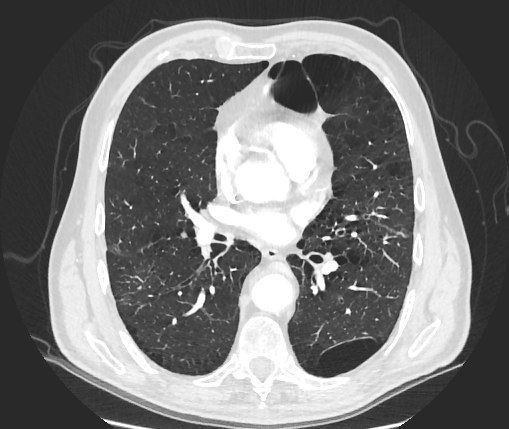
Thoracic CT, transverse slice through the mid lungs, lung window (level -550, width 1400 HU).
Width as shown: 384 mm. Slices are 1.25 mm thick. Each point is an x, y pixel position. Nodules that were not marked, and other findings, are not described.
Description: This slice shows a nodule of about 5 mm in the right mid lung. It lies at (184, 234).